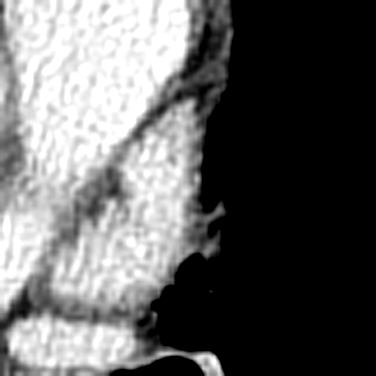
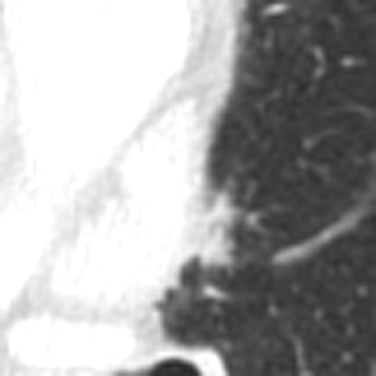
Thoracic CT, magnified axial slice, shown in a soft-tissue window and a lung window.
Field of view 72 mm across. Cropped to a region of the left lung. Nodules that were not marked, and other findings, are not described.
There is an elongated solid lesion in the left lung, abutting the mediastinal or hilar structures, measuring about 15 by 6 mm.